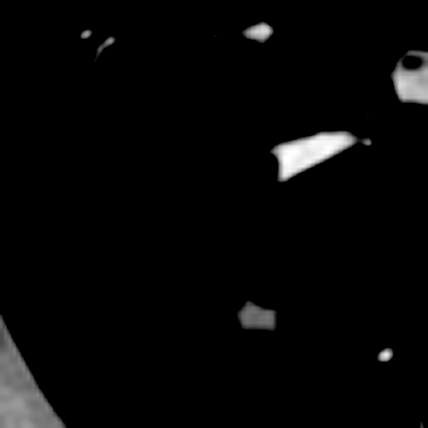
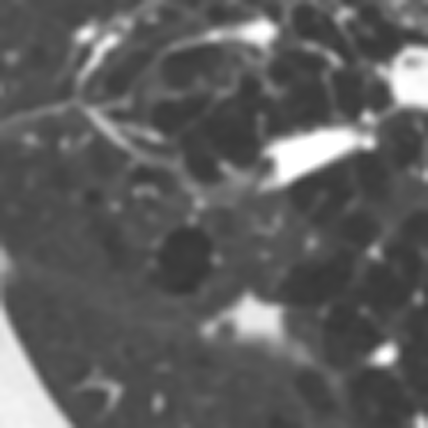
CT of the chest, axial image, magnified, shown in a soft-tissue window and a lung window.
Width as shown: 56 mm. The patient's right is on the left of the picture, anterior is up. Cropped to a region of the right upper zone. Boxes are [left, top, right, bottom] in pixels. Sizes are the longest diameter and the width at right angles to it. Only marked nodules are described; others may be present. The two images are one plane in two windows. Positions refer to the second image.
Lung nodule in the upper zone of the right lung, away from the chest wall, about 5 by 3 mm. It lies within [239, 304, 275, 326].